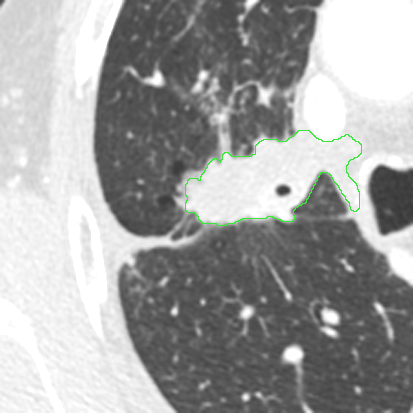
Thoracic CT, axial image, magnified, lung window.
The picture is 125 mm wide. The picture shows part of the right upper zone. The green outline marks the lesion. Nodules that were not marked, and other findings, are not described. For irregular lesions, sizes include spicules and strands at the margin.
- Findings: Solid mass in the right upper lung, in contact with the chest wall pleura, about 56 x 29 mm.